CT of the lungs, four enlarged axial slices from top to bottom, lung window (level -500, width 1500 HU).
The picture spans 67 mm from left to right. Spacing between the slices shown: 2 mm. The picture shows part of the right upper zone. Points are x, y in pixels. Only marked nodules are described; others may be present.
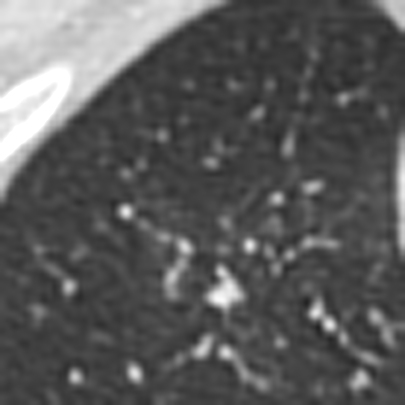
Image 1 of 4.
There is a solid lesion in the upper zone of the right lung, measuring about 5 mm. It lies at (227, 297).
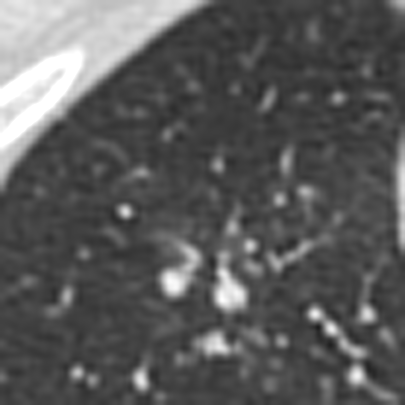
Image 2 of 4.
There are two pulmonary nodules on this slice. (1) 6 mm solid lesion in the upper zone of the right lung, at (178, 285). (2) 6 mm solid lesion in the upper zone of the right lung, at (232, 300).
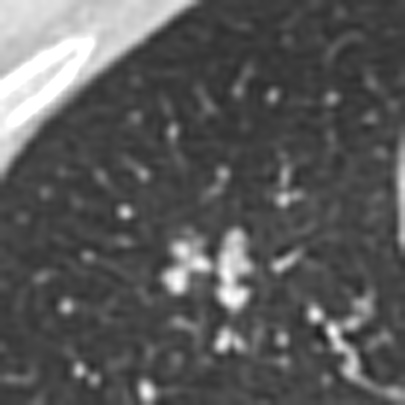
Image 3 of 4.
Two nodules are seen on this slice. (1) 6 mm solid lesion in the right upper lung, at (180, 282). (2) 6 mm solid lesion in the right upper lung, at (235, 299).
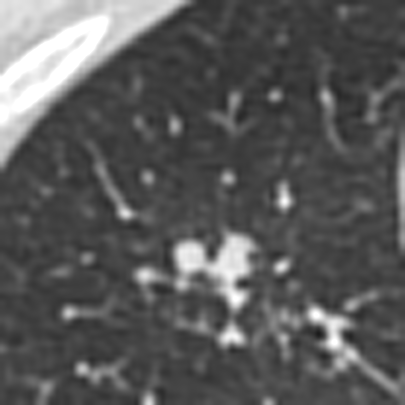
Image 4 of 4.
This slice shows a solid lesion of about 12 x 8 mm in the upper zone of the right lung, surrounded by aerated lung. It is dense throughout, with no ground-glass part.
Impression: These slices show multiple nodules in the right lung.